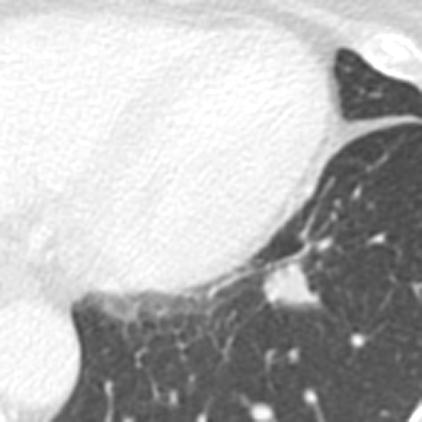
CT of the lungs, axial image, magnified, lung window (level -600, width 1600 HU).
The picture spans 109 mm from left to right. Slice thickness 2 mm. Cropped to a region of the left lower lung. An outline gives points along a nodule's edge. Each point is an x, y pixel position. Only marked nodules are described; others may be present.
- Findings: Solid nodule in the left lower zone, about 18 x 12 mm.
- Appearance: It is of uniform soft-tissue density and hides the vessels within it.
- Position: Its edge follows 265,280 268,301 280,307 329,307 311,290 307,274 298,265 283,268.